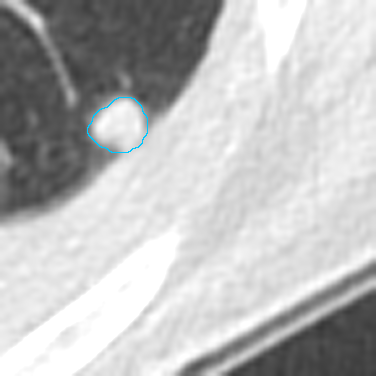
CT of the chest, transverse slice, magnified, lung window settings.
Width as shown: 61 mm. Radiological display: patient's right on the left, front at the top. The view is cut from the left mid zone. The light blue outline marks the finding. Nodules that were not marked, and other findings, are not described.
Rounded solid nodule in the left mid lung, abutting the pleura, about 0.9 x 0.8 cm.